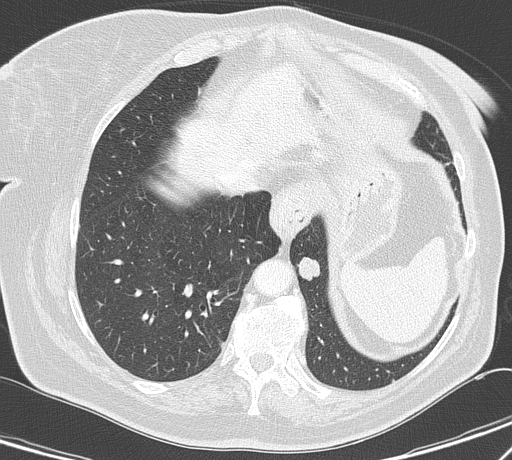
Chest CT, six axial slices from top to bottom, lung window (level -600, width 1600 HU).
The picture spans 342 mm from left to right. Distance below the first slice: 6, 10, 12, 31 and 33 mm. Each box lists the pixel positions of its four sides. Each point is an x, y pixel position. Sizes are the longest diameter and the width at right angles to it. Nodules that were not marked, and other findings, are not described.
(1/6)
A round solid pulmonary nodule is seen in the left lower lobe; it measures about 1.6 x 1.5 cm on this slice. Position: left=299, top=258, right=320, bottom=280.
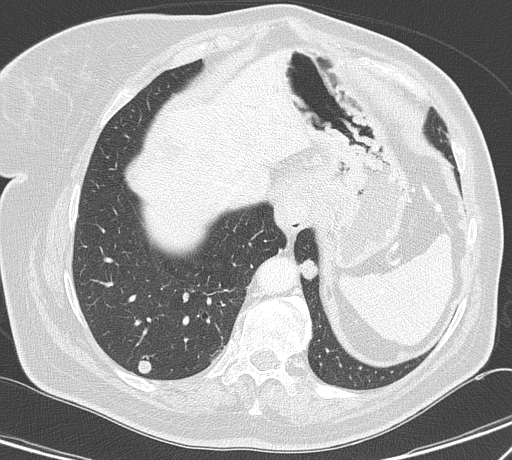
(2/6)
There are two pulmonary nodules on this slice. (1) Solid pulmonary nodule, 1.0 x 1.0 cm, in the right lower lobe, posteriorly, within left=138, top=361, right=151, bottom=374. (2) Solid pulmonary nodule, 1.5 x 1.2 cm, in the left lower lobe, within left=301, top=259, right=319, bottom=281.
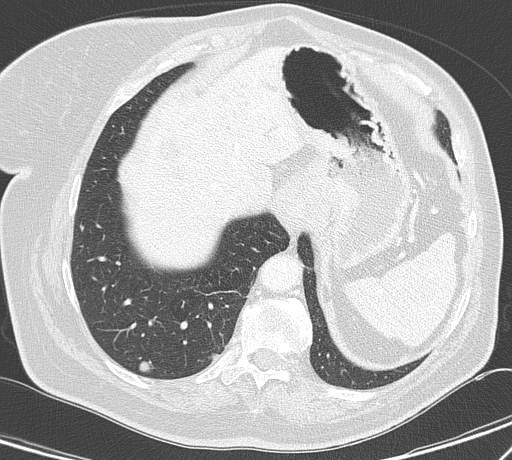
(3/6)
A solid pulmonary nodule is seen in the right lower lobe, posterior; it measures about 0.8 x 0.7 cm on this slice. Its bounding box is left=139, top=362, right=151, bottom=371.
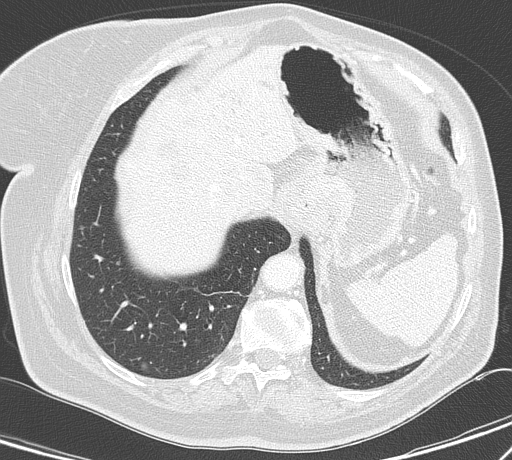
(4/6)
There is a solid pulmonary nodule in the right lower lobe, posteriorly, measuring about 0.6 x 0.5 cm. This slice passes near its lower edge. Its bounding box is left=141, top=362, right=148, bottom=369.
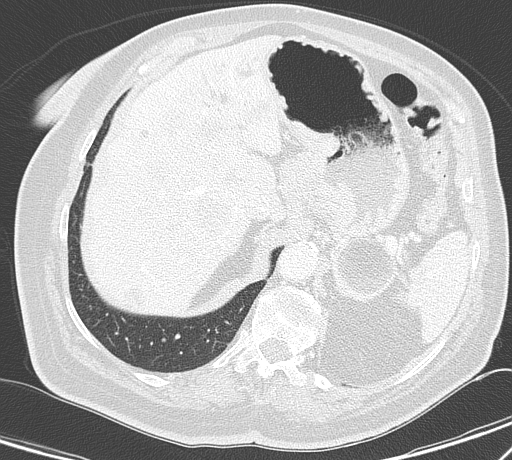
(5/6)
There is a pulmonary nodule in the right lower lung, posteriorly, surrounded by aerated lung, measuring about 0.4 x 0.4 cm. Location on the image: (163, 340).
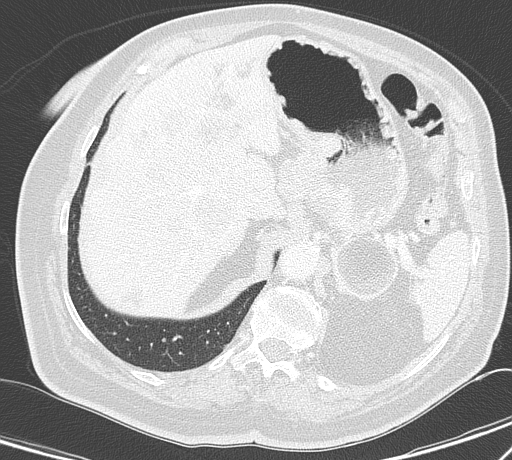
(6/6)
There is a pulmonary nodule in the right lower zone, posteriorly, surrounded by aerated lung, measuring about 0.4 x 0.3 cm. Location on the image: (164, 340).
Impression: Multiple pulmonary nodules in both lungs.